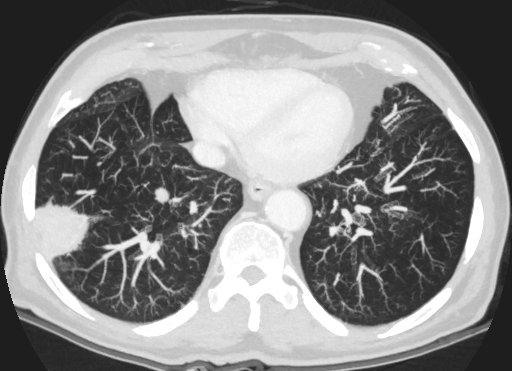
CT of the chest, 8 mm axial MIP, lung window (level -450, width 1500 HU).
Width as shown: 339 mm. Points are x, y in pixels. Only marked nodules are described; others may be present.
Two lesions are seen on this projection. (1) Solid mass, 38 x 37 mm, in the right lower lung, at (61, 229). (2) 10 x 10 mm solid nodule in the right lower zone, at (162, 196).